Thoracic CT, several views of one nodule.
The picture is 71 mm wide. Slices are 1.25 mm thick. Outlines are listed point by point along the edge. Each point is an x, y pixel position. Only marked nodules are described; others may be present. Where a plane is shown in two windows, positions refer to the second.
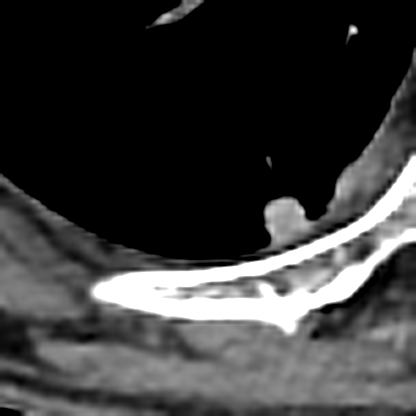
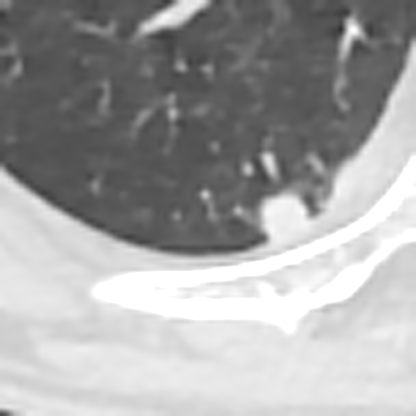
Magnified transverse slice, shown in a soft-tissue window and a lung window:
There is a round solid nodule in the lung, measuring about 10 x 8 mm. It is dense throughout, with no ground-glass part. Its edge follows 292,192 270,198 257,213 258,227 280,243 300,238 311,225 310,204.
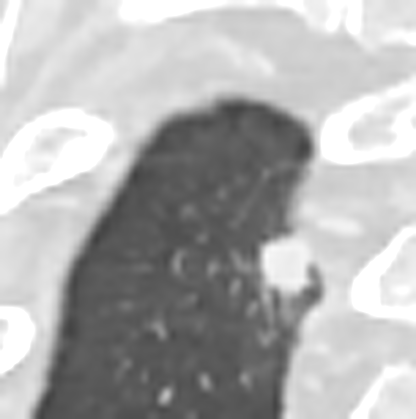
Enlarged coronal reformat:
About 11 x 10 mm here. Its edge follows 279,235 259,251 258,267 281,298 291,300 309,285 315,252 308,243.
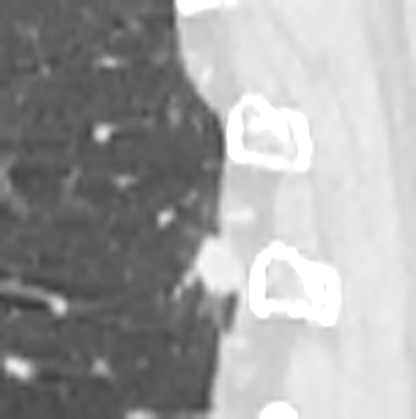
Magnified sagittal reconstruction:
It measures about 12 x 9 mm on this plane. Its edge follows 208,235 190,274 212,300 225,300 239,289 242,261.
Impression: Solid nodule in the lung. It measures 10 x 8 mm on its widest slice and 11 mm from top to bottom, volume about 440 mm³.